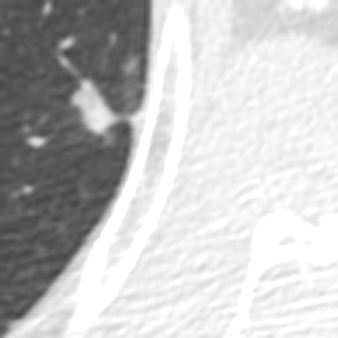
Thoracic CT, series of five magnified axial images, cranial to caudal, lung window.
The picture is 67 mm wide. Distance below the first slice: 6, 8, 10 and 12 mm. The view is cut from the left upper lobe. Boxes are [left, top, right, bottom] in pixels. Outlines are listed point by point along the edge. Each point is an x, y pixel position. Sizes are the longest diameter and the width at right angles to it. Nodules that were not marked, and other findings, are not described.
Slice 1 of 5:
This slice shows a solid nodule of about 1.2 x 0.8 cm in the left upper lobe. Outline: 86,78 74,97 74,106 88,131 103,136 118,117.
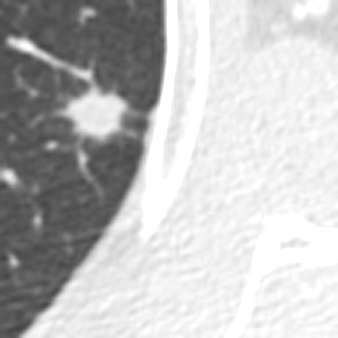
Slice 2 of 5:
About 1.1 x 0.8 cm here. Its outline runs through 71,107 81,131 89,136 112,135 126,109 118,99 96,95.
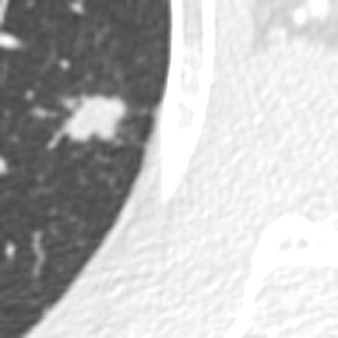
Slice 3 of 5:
It measures about 1.2 x 0.8 cm on this slice. Outline: 126,108 100,99 87,102 70,133 76,140 96,134 114,136.
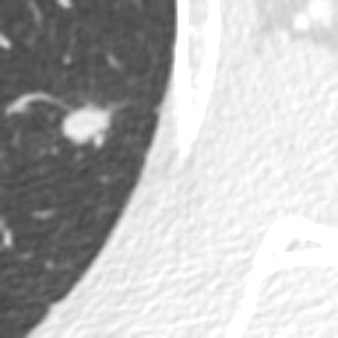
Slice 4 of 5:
At this level it is about 0.9 x 0.6 cm. It is larger on the slices above. Outline: 67,121 67,135 76,140 108,128 103,113 79,113.
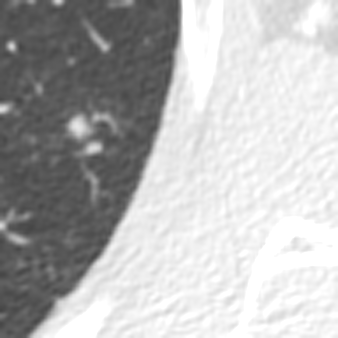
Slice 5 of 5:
It measures about 0.4 x 0.4 cm on this slice. It is larger on the slices above. Its bounding box is [71, 116, 91, 136].
IMPRESSION: Solid nodule in the left upper lobe, up to 1.2 cm on these images.